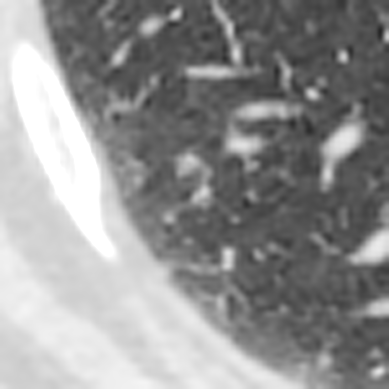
Chest CT, targeted transverse slice, lung window.
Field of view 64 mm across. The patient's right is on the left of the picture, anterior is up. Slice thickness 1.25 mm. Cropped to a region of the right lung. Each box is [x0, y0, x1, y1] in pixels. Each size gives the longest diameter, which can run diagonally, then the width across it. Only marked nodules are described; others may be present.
Description: Pulmonary nodule in the right lung, peripheral, about 0.6 x 0.4 cm. Position: [176, 156, 211, 181].
Impression: Right lung: pulmonary nodule, 0.5 cm in average diameter.